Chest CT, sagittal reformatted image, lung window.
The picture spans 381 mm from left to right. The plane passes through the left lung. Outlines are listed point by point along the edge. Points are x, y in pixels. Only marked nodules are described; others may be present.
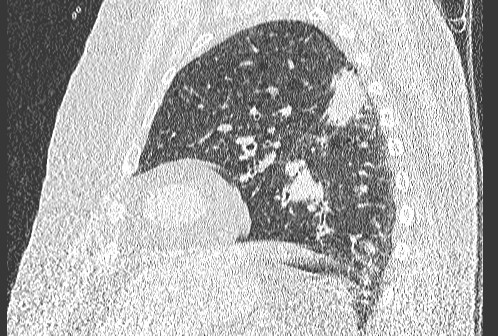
Description: There is a solid mass in the left upper zone, posterior, measuring about 45 x 35 mm. Its edge follows 353,70 341,69 331,82 333,94 325,113 338,121 337,126 353,123 371,108 364,83.
Summary: Left upper lung: solid mass, 45 mm.